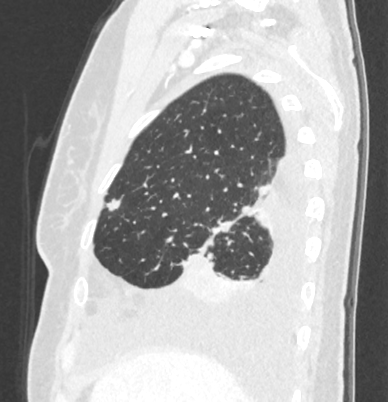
Chest CT with intravenous contrast, sagittal reconstruction, lung window.
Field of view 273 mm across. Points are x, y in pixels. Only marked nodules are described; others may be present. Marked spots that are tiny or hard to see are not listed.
This plane shows at least three nodules. (1) 1.1 x 0.8 cm solid nodule, anteriorly, at (115, 204). (2) Solid nodule, 0.4 x 0.4 cm, at (212, 246). (3) Solid nodule, 0.7 x 0.6 cm, posteriorly, at (263, 190).